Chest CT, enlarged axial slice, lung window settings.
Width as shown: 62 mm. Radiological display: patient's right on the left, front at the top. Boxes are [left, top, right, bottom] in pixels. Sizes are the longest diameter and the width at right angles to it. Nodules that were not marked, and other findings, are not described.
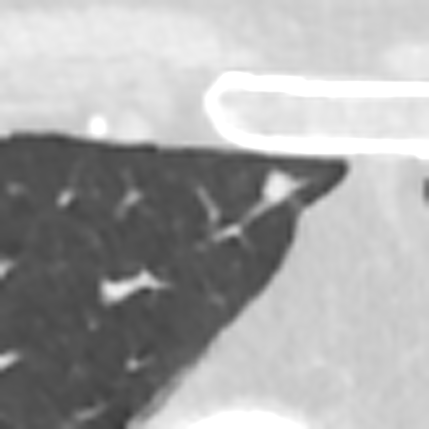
- Findings: A solid lung nodule is seen; it measures about 6 x 4 mm on this slice.
- Position: Its bounding box is [263, 169, 295, 208].